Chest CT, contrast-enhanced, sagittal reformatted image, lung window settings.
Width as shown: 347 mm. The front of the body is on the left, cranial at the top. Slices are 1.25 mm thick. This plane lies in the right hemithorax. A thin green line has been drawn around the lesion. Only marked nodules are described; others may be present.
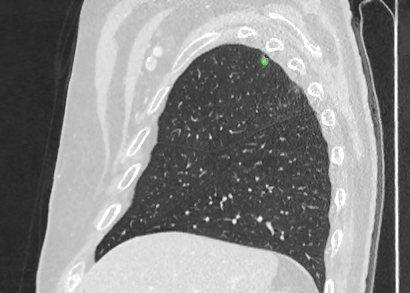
Description: There is a pulmonary nodule in the upper zone of the right lung, posterior, measuring about 4 mm.